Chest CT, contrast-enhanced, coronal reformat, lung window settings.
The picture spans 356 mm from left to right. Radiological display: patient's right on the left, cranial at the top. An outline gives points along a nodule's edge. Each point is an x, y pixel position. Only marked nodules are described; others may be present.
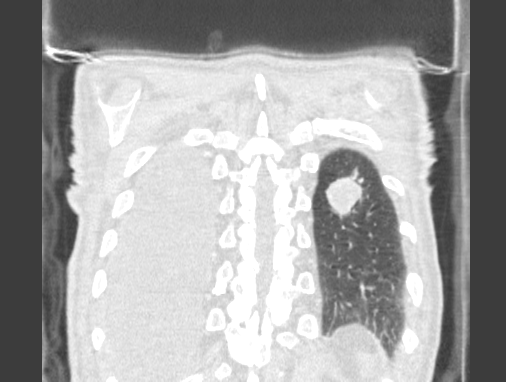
{"findings": "This plane shows a solid mass of about 37 by 24 mm in the left lung.", "appearance": "It is of uniform soft-tissue density and hides the vessels within it.", "position": "Its edge follows 358,167 355,167 350,176 332,181 326,190 332,212 351,214 351,208 362,194 362,188 359,183 362,182 363,178 359,176."}